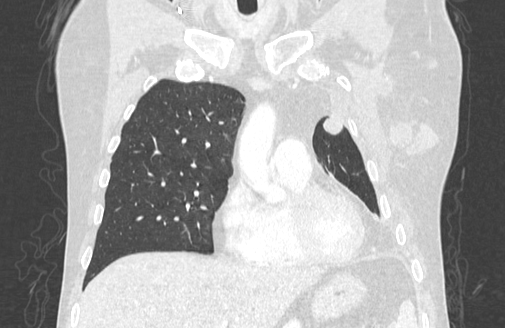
CT of the chest with intravenous contrast, coronal reformat, lung window settings.
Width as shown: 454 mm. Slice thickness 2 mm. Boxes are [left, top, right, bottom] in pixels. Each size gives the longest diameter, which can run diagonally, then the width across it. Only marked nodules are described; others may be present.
FINDINGS: Solid nodule in the left lung, about 1.9 x 1.4 cm. Location on the image: [325, 118, 344, 133].